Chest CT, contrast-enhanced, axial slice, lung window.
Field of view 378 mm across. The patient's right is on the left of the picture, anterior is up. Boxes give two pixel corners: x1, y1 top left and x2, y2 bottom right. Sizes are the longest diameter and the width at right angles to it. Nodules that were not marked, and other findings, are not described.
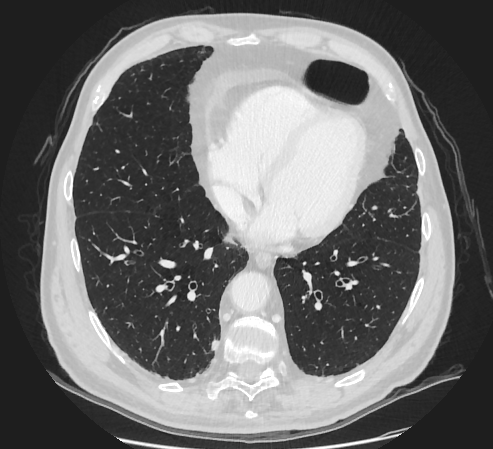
There is a nodule in the lower zone of the right lung, posterior, measuring about 10 by 6 mm. It lies within x1=211 y1=340 x2=219 y2=350.